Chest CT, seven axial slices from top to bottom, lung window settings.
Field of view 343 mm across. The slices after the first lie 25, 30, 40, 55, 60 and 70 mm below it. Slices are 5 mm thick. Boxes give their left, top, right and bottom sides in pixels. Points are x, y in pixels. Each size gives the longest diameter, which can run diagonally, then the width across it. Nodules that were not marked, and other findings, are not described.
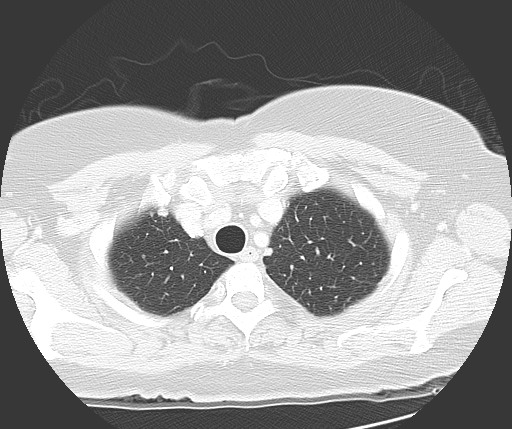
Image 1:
There are two pulmonary nodules on this slice. (1) Lung nodule, 8 x 6 mm, in the right apical zone, anteriorly, within left=157, top=209, right=168, bottom=217. (2) 6 x 4 mm lung nodule in the left apical lung, against the mediastinum or hilum, within left=265, top=249, right=272, bottom=255.
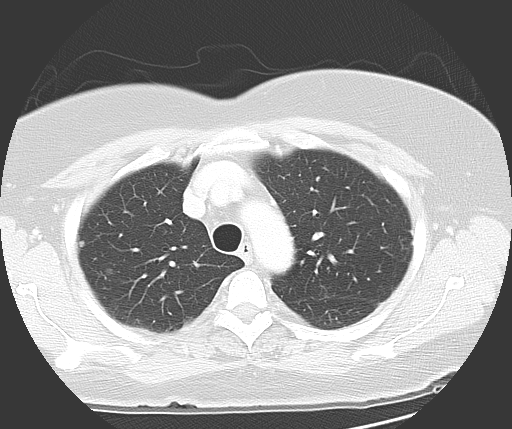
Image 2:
This slice shows a lung nodule of about 6 x 4 mm in the right upper lung, abutting the pleura. Position: left=78, top=241, right=84, bottom=248.
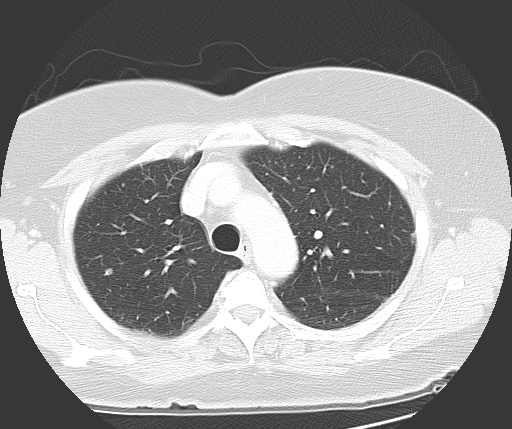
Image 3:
This slice shows three pulmonary nodules. (1) Lung nodule, 6 mm, in the right upper zone, surrounded by aerated lung, within left=106, top=267, right=113, bottom=276. (2) Lung nodule, 4 mm, in the right upper lung, anteriorly, subpleural, at (123, 185). (3) Lung nodule, 4 mm, in the left upper zone, anteriorly, at (332, 167).
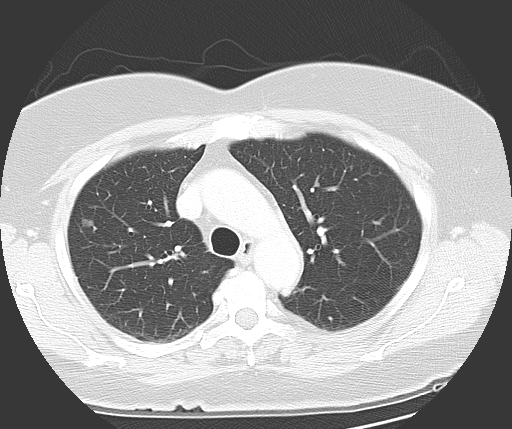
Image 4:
There is a lung nodule in the right upper lung, close to the pleura, measuring about 9 x 6 mm. Position: left=81, top=219, right=94, bottom=227.
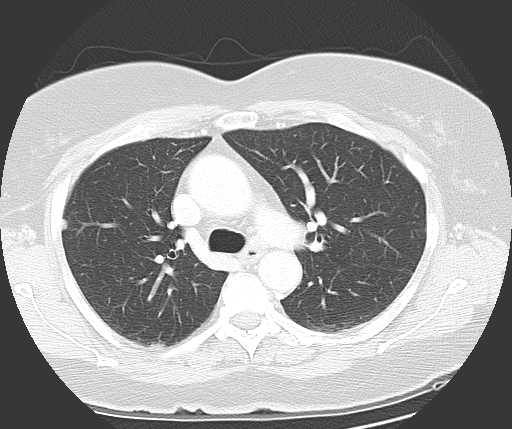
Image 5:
There are two pulmonary nodules on this slice. (1) Lung nodule, 8 x 5 mm, in the upper zone of the right lung, against the costal pleura, at (65, 222). (2) 3 mm lung nodule in the right upper zone, at (132, 278).
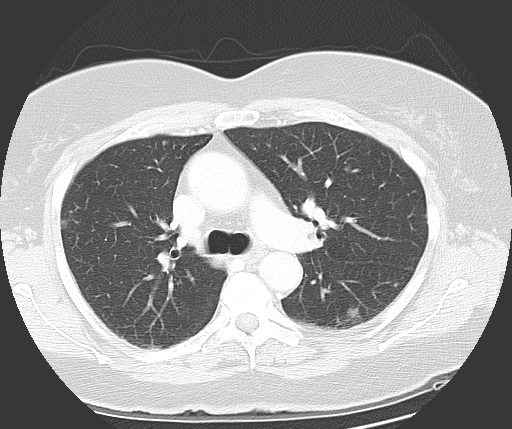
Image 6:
There are five pulmonary nodules on this slice. (1) Lung nodule, 6 mm, in the upper zone of the right lung, against the costal pleura, within left=60, top=220, right=66, bottom=227. (2) 3 mm lung nodule in the right lung, peripheral, at (71, 211). (3) 5 mm lung nodule in the right lung, anterior, close to the pleura, within left=162, top=141, right=168, bottom=146. (4) 9 mm solid lung nodule in the left lung, posteriorly, within left=348, top=307, right=359, bottom=318. (5) Lung nodule, 4 mm, in the left lung, posterior, close to the pleura, at (396, 285).
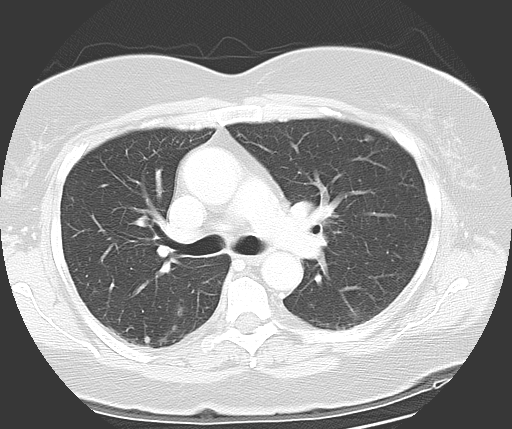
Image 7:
There are four pulmonary nodules on this slice. (1) 5 mm lung nodule in the right lung, posteriorly, abutting the pleura, at (147, 339). (2) Lung nodule, 5 x 3 mm, in the right lung, posterior, close to the pleura, at (174, 328). (3) 5 mm lung nodule in the right lung, posterior, at (180, 312). (4) Lung nodule, 7 x 4 mm, in the left lung, anteriorly, in contact with the chest wall pleura, within left=365, top=135, right=375, bottom=141.
IMPRESSION: Multiple pulmonary nodules in both lungs.